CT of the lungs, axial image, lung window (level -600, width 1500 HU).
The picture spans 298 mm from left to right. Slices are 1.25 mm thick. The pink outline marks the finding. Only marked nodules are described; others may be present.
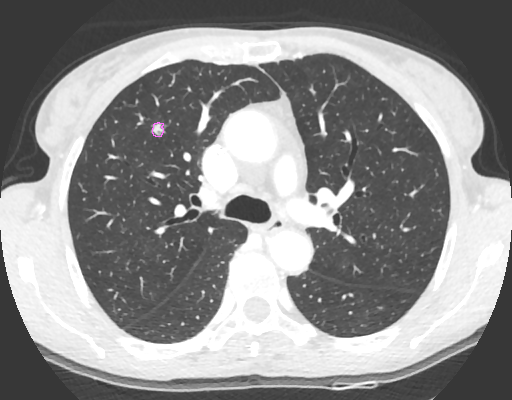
Findings: Nodule in the upper zone of the right lung, anterior, away from the chest wall, about 8 mm.
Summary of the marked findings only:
Right upper lung: nodule, 7 mm in average diameter.